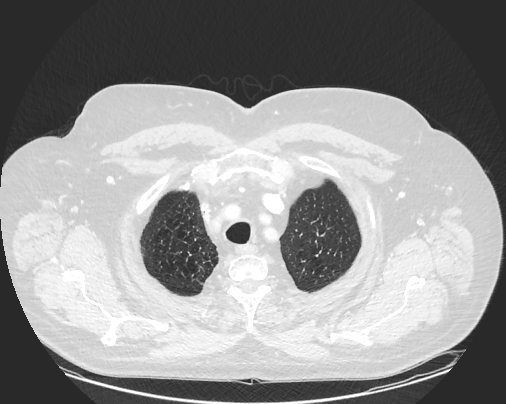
Thoracic CT with intravenous contrast, six axial slices from top to bottom, lung window settings.
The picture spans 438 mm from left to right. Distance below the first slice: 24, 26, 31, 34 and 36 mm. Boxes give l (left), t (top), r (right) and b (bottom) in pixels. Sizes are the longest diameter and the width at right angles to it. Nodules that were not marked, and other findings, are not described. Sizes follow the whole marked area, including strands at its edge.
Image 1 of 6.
No nodule is recorded at this level.
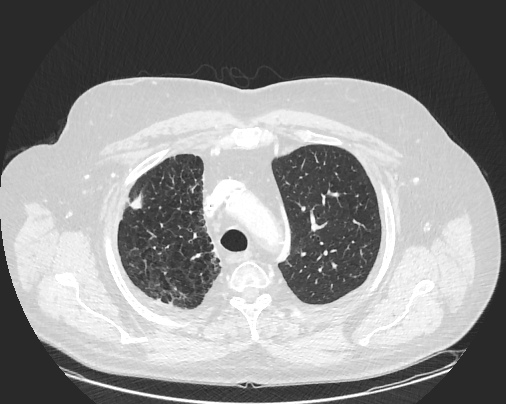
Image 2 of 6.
This slice shows a solid pulmonary nodule of about 16 x 12 mm in the right upper lobe. Its bounding box is l=129, t=192, r=142, b=210.
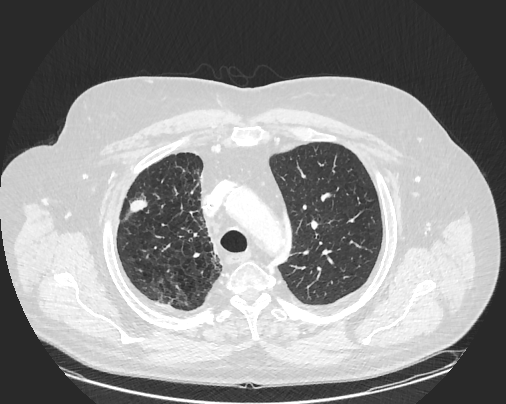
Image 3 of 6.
The pulmonary nodule measures about 16 x 11 mm here. It is dense throughout, with no ground-glass part. Position: l=131, t=200, r=147, b=212.
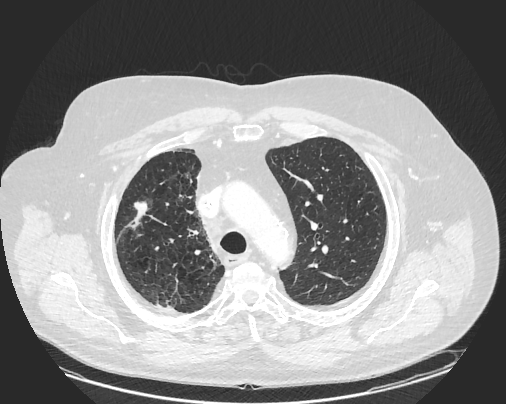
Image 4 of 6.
At this level it is about 25 x 13 mm. Its bounding box is l=131, t=202, r=147, b=226.
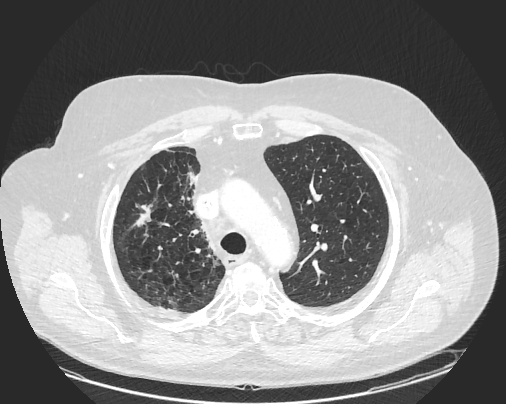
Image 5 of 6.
It measures about 20 x 12 mm on this slice. Position: l=136, t=205, r=152, b=227.
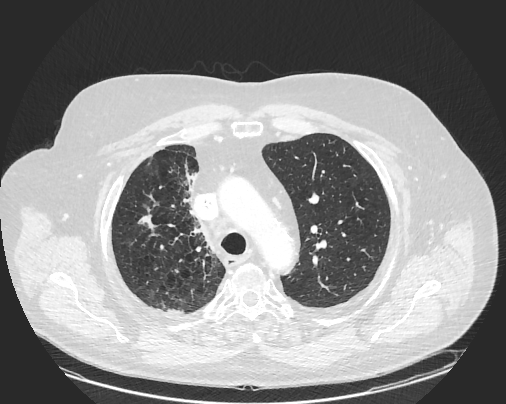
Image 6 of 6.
About 14 x 12 mm here. Location on the image: l=140, t=215, r=155, b=228.
Summary: Solid pulmonary nodule in the right upper lobe, up to 25 mm on these images.